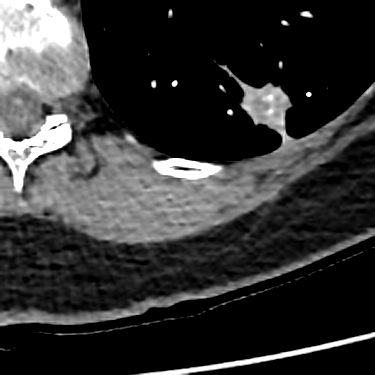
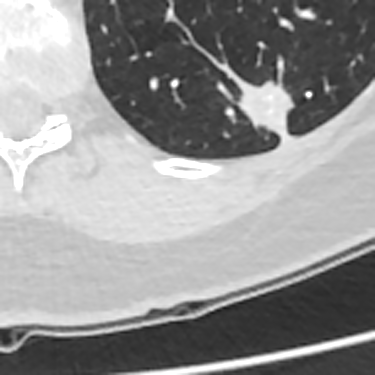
Chest CT, axial slice, magnified, mediastinal window, then lung window.
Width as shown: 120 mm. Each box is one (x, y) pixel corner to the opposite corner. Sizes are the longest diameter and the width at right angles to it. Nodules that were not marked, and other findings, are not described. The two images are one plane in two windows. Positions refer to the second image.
FINDINGS: A solid nodule is seen in the lung; it measures about 2.0 x 1.5 cm on this slice. It is of uniform soft-tissue density and hides the vessels within it. It is of soft-tissue attenuation, about 80 HU. Its bounding box is (240, 84) to (293, 134).
IMPRESSION: Solid nodule in the lung, 2.0 cm.